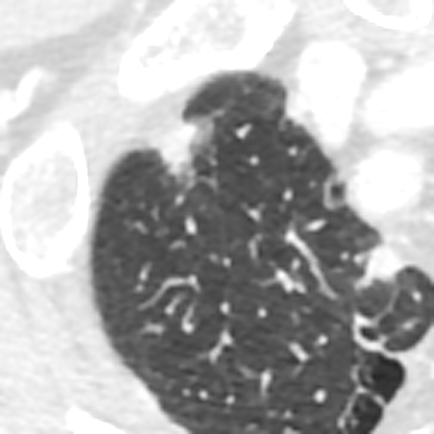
Thoracic CT, seven enlarged axial slices from top to bottom, lung window (level -550, width 1400 HU).
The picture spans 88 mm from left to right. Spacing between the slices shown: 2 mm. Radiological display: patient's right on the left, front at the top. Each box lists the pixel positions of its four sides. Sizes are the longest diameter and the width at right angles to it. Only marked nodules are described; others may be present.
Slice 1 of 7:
A solid nodule is seen in the lung; it measures about 11 x 10 mm on this slice. Its bounding box is left=143, top=114, right=195, bottom=164.
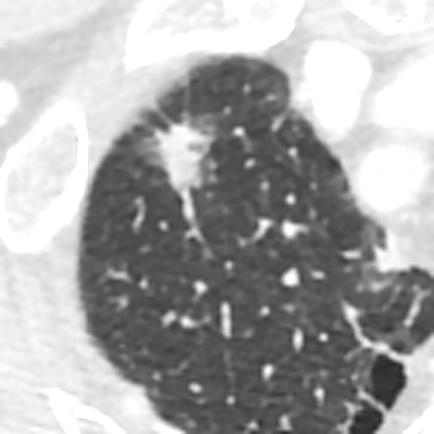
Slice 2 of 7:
A solid nodule is seen in the lung; it measures about 12 x 8 mm on this slice. Its bounding box is left=160, top=127, right=201, bottom=184.
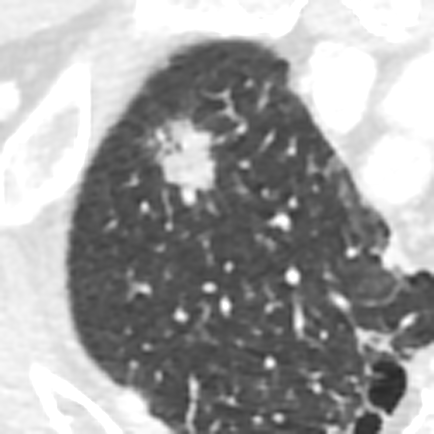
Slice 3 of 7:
An irregularly shaped solid nodule is seen in the lung; it measures about 12 x 11 mm on this slice. It is of uniform soft-tissue density and hides the vessels within it. It lies within left=165, top=129, right=212, bottom=185.
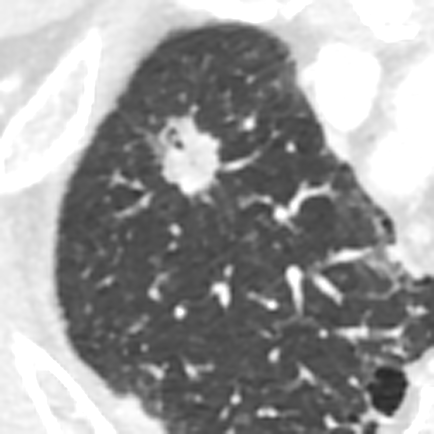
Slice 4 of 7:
Solid nodule in the lung, about 15 x 11 mm. It lies within left=165, top=121, right=216, bottom=192.
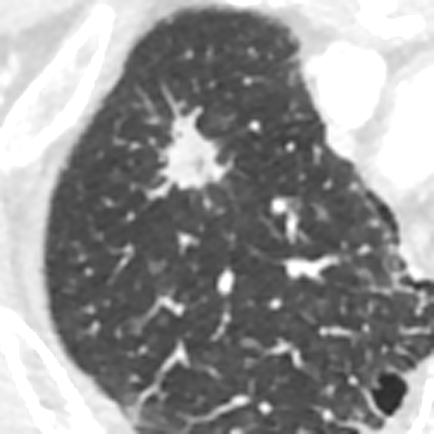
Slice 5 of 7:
A lobulated or irregular solid nodule is seen in the lung; it measures about 14 x 11 mm on this slice. Its bounding box is left=166, top=117, right=222, bottom=185.
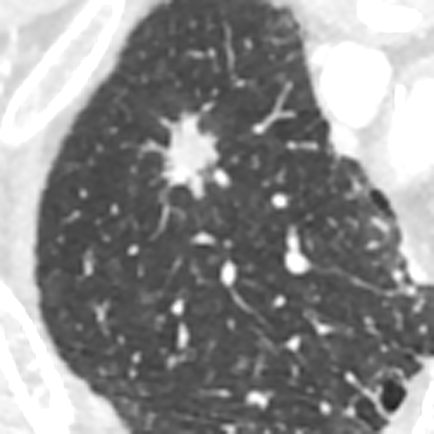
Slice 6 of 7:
There is a solid nodule in the lung, measuring about 14 x 10 mm. It lies within left=167, top=117, right=215, bottom=182.
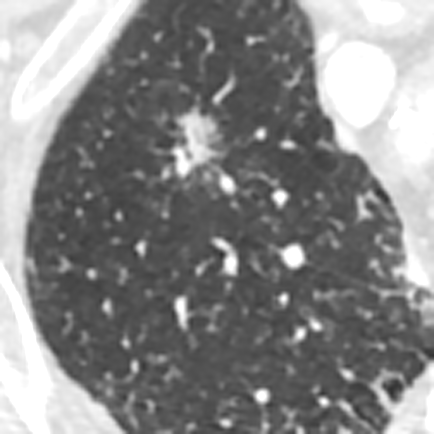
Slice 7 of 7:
There is a solid nodule in the lung, measuring about 9 x 4 mm. Location on the image: left=186, top=117, right=208, bottom=161.
Conclusion: Solid nodule in the lung, up to 15 mm on these images.